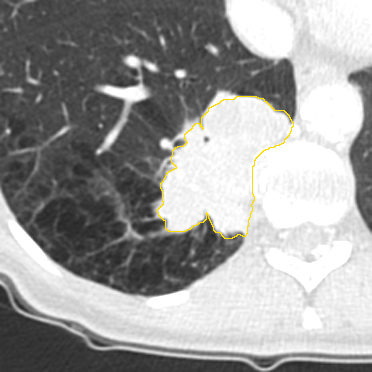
Chest CT, enlarged transverse slice, lung window.
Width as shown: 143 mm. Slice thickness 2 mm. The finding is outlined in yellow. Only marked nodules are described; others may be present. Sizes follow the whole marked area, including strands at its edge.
Findings: A solid mass is seen in the lung; it measures about 63 by 44 mm on this slice.